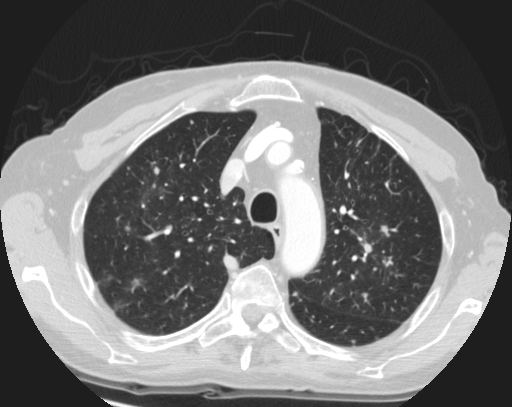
CT of the chest, contrast-enhanced, axial slice at the level of the upper lung zones, lung window settings.
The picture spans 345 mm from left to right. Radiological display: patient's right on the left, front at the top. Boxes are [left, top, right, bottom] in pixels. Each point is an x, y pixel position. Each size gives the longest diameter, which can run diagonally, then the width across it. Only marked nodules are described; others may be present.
{"findings": "There are four pulmonary nodules on this slice. (1) 0.4 x 0.3 cm nodule in the right upper lung, anteriorly, close to the pleura, at (192, 122). (2) Nodule, 0.4 x 0.4 cm, in the left upper lung, posteriorly, at (295, 294). (3) 0.5 x 0.4 cm nodule in the upper zone of the left lung, posteriorly, away from the chest wall, within [362, 293, 368, 298]. (4) Nodule, 0.6 x 0.5 cm, in the left upper zone, surrounded by aerated lung, within [380, 225, 388, 232].", "impression": "Four pulmonary nodules in both lungs, the largest 0.6 cm on this slice."}